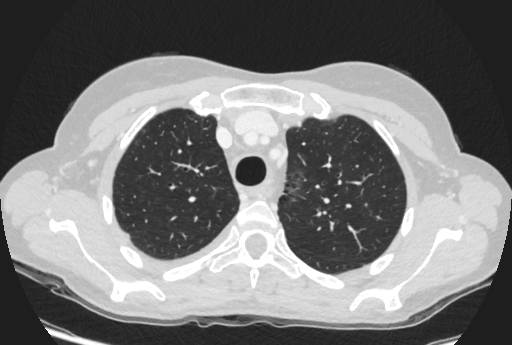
Thoracic CT, axial image at the level of the upper lung zones, lung window settings.
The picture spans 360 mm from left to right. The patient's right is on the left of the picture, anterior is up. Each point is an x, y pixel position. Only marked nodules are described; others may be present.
- Findings: There is a nodule in the left upper lobe, measuring about 0.3 x 0.3 cm.
- Position: (366, 204).